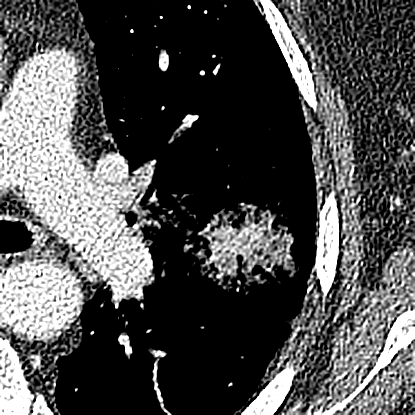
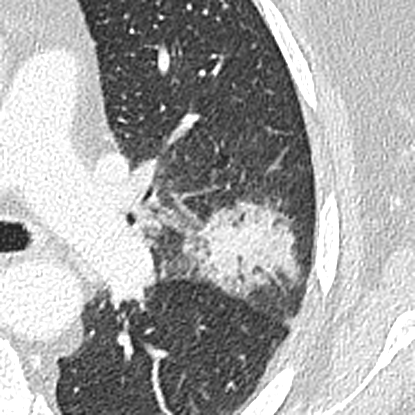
Chest CT, axial image, magnified, mediastinal window, then lung window.
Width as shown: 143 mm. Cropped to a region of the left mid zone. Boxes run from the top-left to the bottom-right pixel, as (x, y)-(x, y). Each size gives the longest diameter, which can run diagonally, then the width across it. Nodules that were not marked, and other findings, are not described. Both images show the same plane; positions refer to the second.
This slice shows a solid mass of about 44 x 36 mm in the left mid lung, close to the pleura. It lies about 2 mm from the chest wall pleura. Its bounding box is (176, 198)-(299, 301).